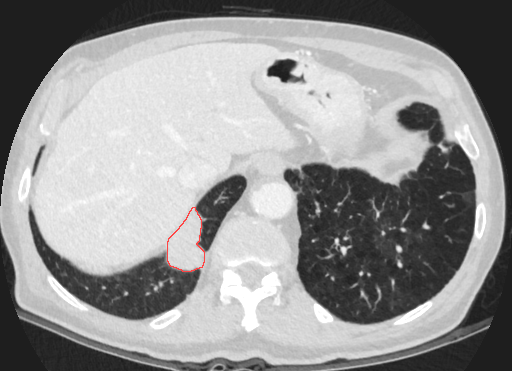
CT of the chest, axial image, lung window (level -450, width 1500 HU).
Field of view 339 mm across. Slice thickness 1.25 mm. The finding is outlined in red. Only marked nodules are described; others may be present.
On this image: This slice shows a solid lung mass of about 42 x 25 mm in the basal zone of the right lung.